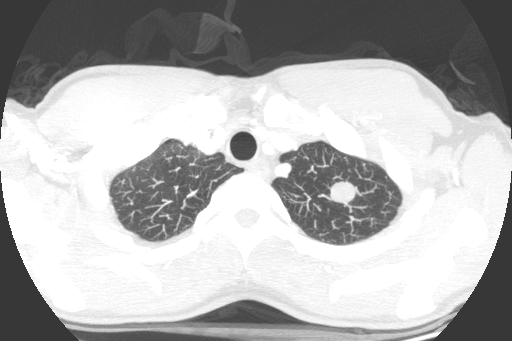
CT of the lungs, axial maximum intensity projection, 11 mm slab, lung window (level -600, width 1500 HU).
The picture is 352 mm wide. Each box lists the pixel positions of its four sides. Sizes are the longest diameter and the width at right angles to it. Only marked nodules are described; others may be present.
This projection shows a solid nodule of about 2.0 x 1.7 cm in the left upper lobe. It lies within left=330, top=181, right=356, bottom=205.